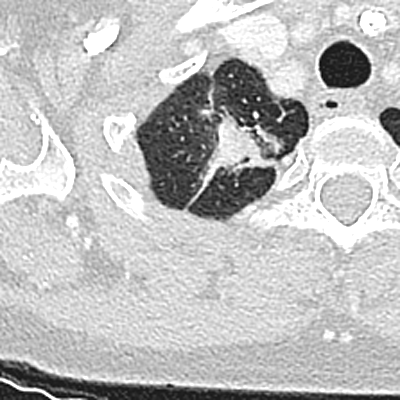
CT of the chest, targeted transverse slice, lung window settings.
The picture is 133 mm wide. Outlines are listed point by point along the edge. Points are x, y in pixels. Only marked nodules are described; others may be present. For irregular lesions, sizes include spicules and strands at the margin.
Solid nodule in the lung, about 25 by 21 mm. Its outline runs through 230,114 221,122 219,149 212,162 207,184 221,168 256,169 273,162 262,158 257,144 236,124.